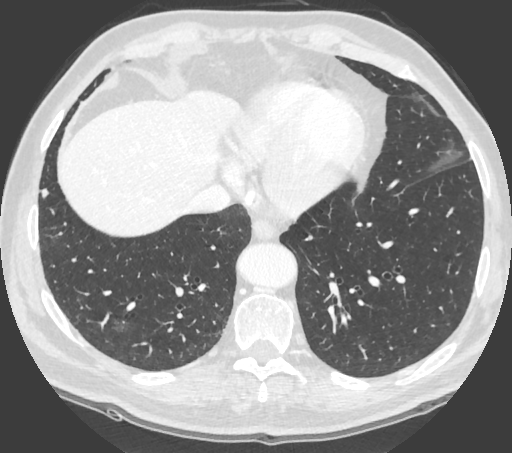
Thoracic CT, contrast-enhanced, an overview slice, then enlarged views.
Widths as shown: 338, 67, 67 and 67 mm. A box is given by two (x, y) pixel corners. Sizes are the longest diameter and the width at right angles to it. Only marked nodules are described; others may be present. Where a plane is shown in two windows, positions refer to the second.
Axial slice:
This slice shows a pulmonary nodule of about 0.5 x 0.4 cm in the right lower lung. Its bounding box is (42, 189)-(48, 197).
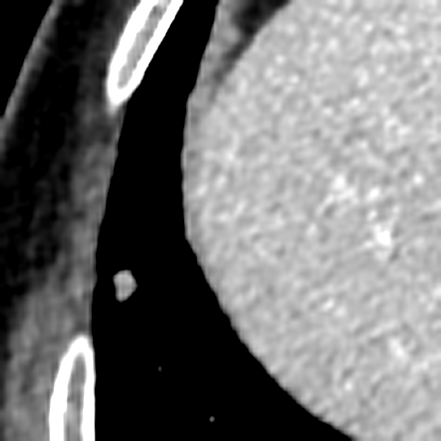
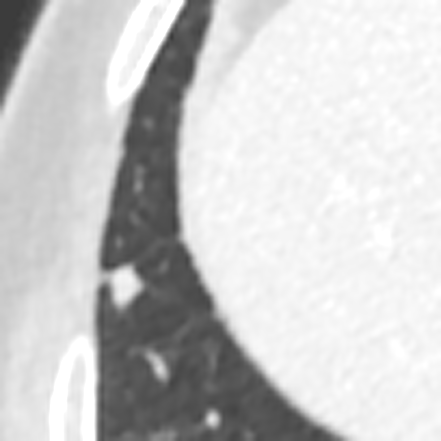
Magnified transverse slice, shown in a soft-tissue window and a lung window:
There is a pulmonary nodule in the right lower lung, measuring about 0.5 x 0.4 cm. Its bounding box is (113, 268)-(141, 306).
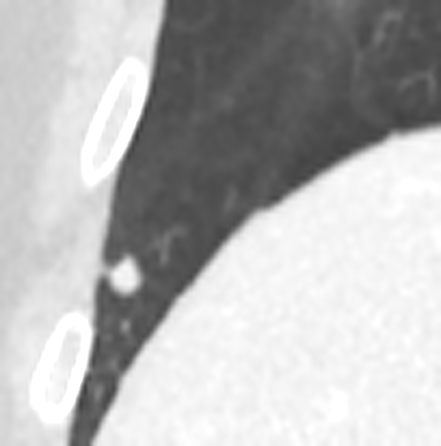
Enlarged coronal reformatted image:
There is a pulmonary nodule in the lower zone of the right lung, measuring about 0.6 x 0.4 cm. It lies within (113, 256)-(137, 294).
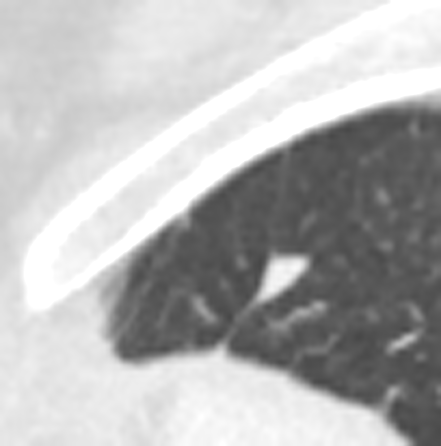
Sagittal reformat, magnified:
A pulmonary nodule is seen in the lower zone of the right lung; it measures about 0.8 x 0.5 cm on this plane. Position: (267, 256)-(305, 294).
IMPRESSION: Pulmonary nodule in the right lower zone, up to 0.8 cm on these images.